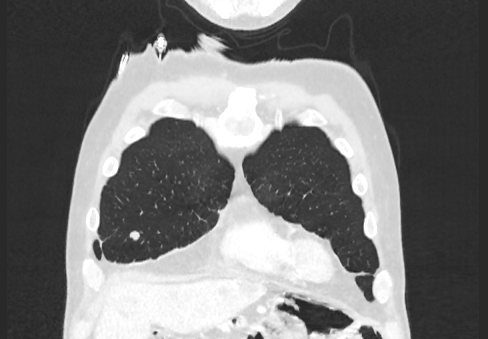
CT of the chest with intravenous contrast, coronal reconstruction, lung window (level -550, width 1400 HU).
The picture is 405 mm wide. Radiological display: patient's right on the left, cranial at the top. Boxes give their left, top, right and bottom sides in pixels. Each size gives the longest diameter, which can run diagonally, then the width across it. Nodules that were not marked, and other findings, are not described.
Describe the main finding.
There is a rounded solid nodule in the lower zone of the right lung, measuring about 0.8 x 0.8 cm.
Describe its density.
It is dense throughout, with no ground-glass part.
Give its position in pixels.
Location on the image: left=130, top=231, right=139, bottom=240.